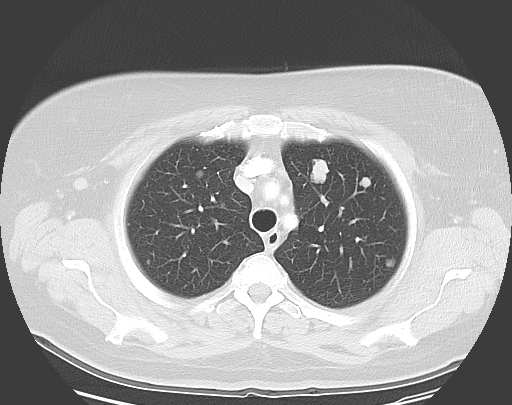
CT of the lungs, axial slice through the upper lungs, lung window.
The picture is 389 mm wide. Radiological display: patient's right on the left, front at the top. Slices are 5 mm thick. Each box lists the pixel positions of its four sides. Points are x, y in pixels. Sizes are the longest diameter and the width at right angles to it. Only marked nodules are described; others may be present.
FINDINGS: This slice shows six pulmonary nodules. (1) 3 mm lung nodule in the upper zone of the right lung, in contact with the chest wall pleura, at (128, 224). (2) 4 mm lung nodule in the right upper lung, posterior, peripheral, at (148, 262). (3) Lung nodule, 6 mm, in the right upper lung, anterior, within left=196, top=171, right=202, bottom=178. (4) 20 x 15 mm lung nodule in the left upper lung, anteriorly, within left=310, top=159, right=329, bottom=184. (5) Lung nodule, 9 mm, in the upper zone of the left lung, anterior, within left=359, top=178, right=370, bottom=187. (6) Lung nodule, 8 mm, in the upper zone of the left lung, posteriorly, peripheral, within left=386, top=260, right=394, bottom=268.
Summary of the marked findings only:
Six pulmonary nodules in both lungs, the largest 20 mm on this slice.